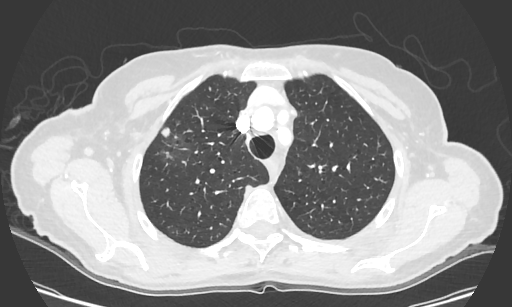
CT of the chest, contrast-enhanced, axial slice, lung window settings.
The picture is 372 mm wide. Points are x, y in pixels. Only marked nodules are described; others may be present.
On this image: A solid lesion is seen in the right upper lobe, in contact with the chest wall pleura; it measures about 6 mm on this slice. It is dense throughout, with no ground-glass part. It lies at (166, 132).